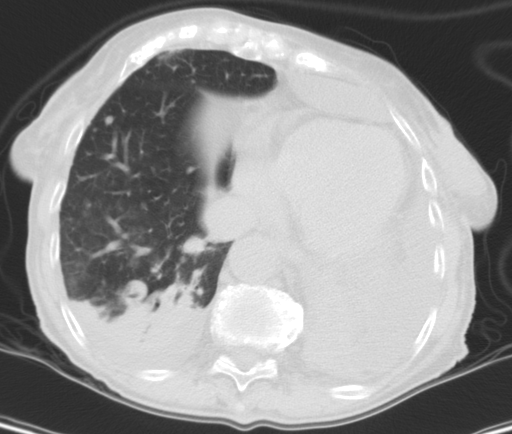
Thoracic CT without contrast, axial slice, lung window.
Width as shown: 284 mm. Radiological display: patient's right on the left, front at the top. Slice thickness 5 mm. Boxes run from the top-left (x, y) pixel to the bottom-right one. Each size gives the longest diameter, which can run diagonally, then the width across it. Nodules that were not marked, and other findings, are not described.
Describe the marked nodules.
Two lesions are seen on this slice. (1) Nodule, 7 mm, in the right lung, anteriorly, close to the pleura, within (104, 114) to (114, 124). (2) Solid lesion, 80 x 56 mm, in the right lung, posteriorly, within (70, 267) to (214, 371).